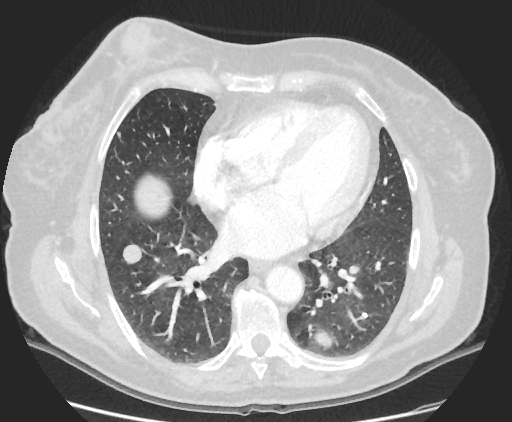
CT of the lungs with intravenous contrast, six axial slices from top to bottom, lung window (level -500, width 1500 HU).
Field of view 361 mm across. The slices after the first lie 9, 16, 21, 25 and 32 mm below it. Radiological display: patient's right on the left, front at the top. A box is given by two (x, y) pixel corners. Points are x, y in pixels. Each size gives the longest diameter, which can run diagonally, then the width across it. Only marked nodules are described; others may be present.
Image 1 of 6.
This slice shows two pulmonary nodules. (1) 14 x 13 mm lung nodule in the right lower lung, within (124, 245)-(141, 264). (2) Solid lung nodule, 15 x 10 mm, in the left lower lobe, posterior, within (315, 332)-(332, 348).
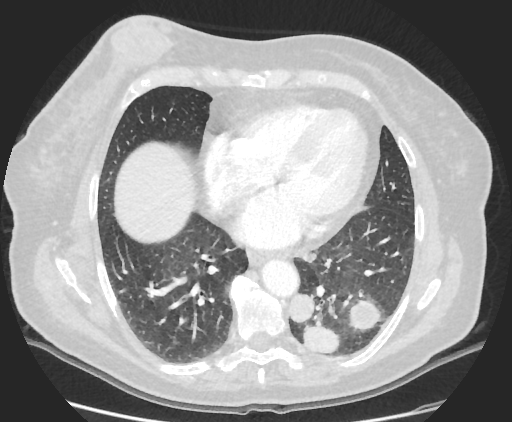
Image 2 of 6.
There are four pulmonary nodules on this slice. (1) 22 x 17 mm solid lung nodule in the left lower lobe, posteriorly, within (289, 294)-(314, 321). (2) Solid lung nodule, 7 mm, in the left lower lobe, within (308, 254)-(316, 262). (3) Solid lung nodule, 26 x 18 mm, in the left lower lobe, posteriorly, within (304, 327)-(339, 352). (4) Solid lung nodule, 22 x 19 mm, in the left lower lobe, posterior, within (350, 301)-(379, 329).
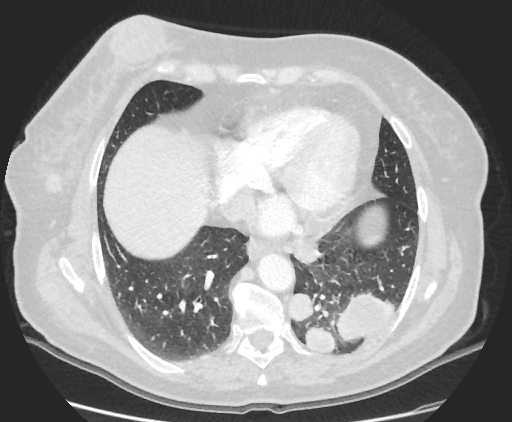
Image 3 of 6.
This slice shows four pulmonary lesions. (1) Solid lung nodule, 21 x 19 mm, in the left lower lobe, posterior, within (289, 295)-(313, 321). (2) Solid lung nodule, 18 x 13 mm, in the left lower lobe, within (295, 243)-(318, 264). (3) 23 x 19 mm solid lung nodule in the left lower lobe, posterior, within (306, 328)-(336, 353). (4) Solid mass, 44 x 31 mm, in the left lower lobe, posteriorly, within (337, 293)-(395, 341).
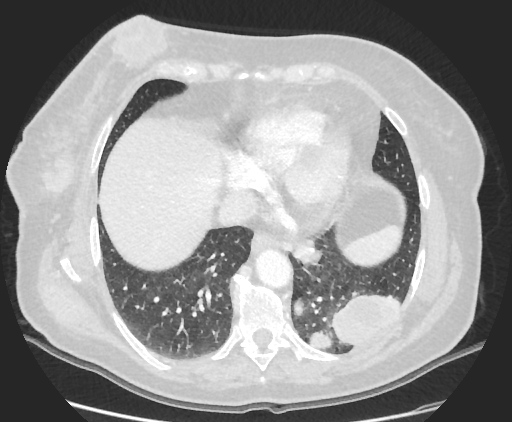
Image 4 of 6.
Four lesions are seen on this slice. (1) 13 x 7 mm solid lung nodule in the left lower lobe, posterior, within (295, 298)-(303, 316). (2) Solid lung nodule, 12 x 7 mm, in the left lower lobe, within (309, 251)-(321, 265). (3) Solid lung nodule, 17 x 12 mm, in the left lower lobe, posteriorly, within (309, 332)-(332, 349). (4) 50 x 30 mm solid mass in the left lower lobe, posterior, within (332, 295)-(397, 345).
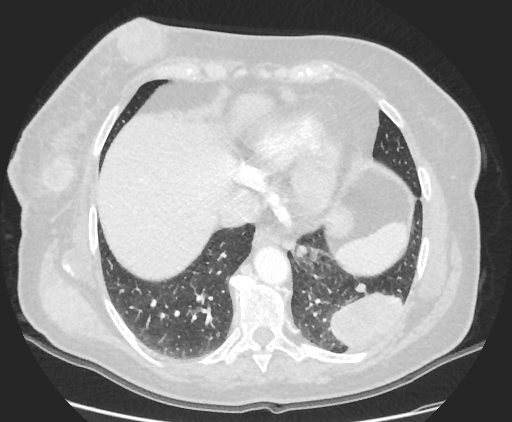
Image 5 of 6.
This slice shows two pulmonary lesions. (1) 7 mm lung nodule in the lower zone of the left lung, within (297, 246)-(306, 255). (2) Solid mass, 53 x 31 mm, in the left lower lobe, posterior, within (330, 292)-(401, 345).
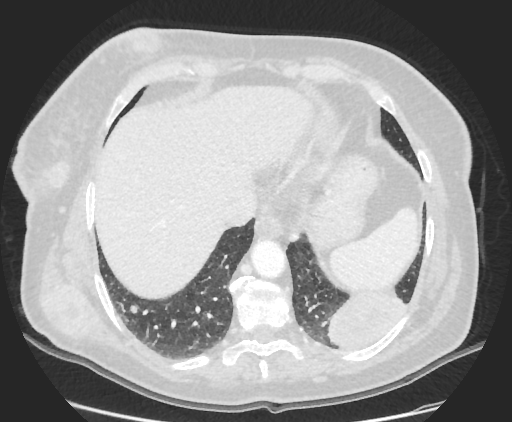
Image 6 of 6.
Two lesions are seen on this slice. (1) 6 x 4 mm lung nodule in the right lower zone, posterior, at (133, 308). (2) 60 x 36 mm solid mass in the left lower lobe, posterior, within (328, 292)-(407, 348).
IMPRESSION: These slices show multiple lesions in both lungs.